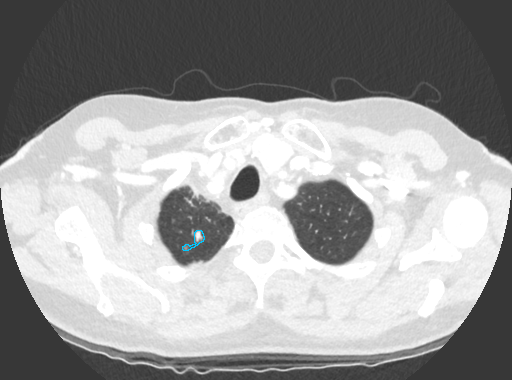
Chest CT, contrast-enhanced, axial image, lung window settings.
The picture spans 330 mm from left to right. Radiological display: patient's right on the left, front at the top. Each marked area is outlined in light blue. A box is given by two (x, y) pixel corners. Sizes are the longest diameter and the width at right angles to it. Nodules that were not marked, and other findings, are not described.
{"findings": "This slice shows at least two nodules. (1) Cluster of touching nodules or irregular nodule, 8 by 3 mm, in the upper zone of the right lung, posterior, within (183, 245)-(194, 249). (2) Solid nodule, 8 by 6 mm, in the right upper lobe, within (195, 231)-(203, 244).", "impression": "Multiple pulmonary nodules in the right lung, up to 8 mm here."}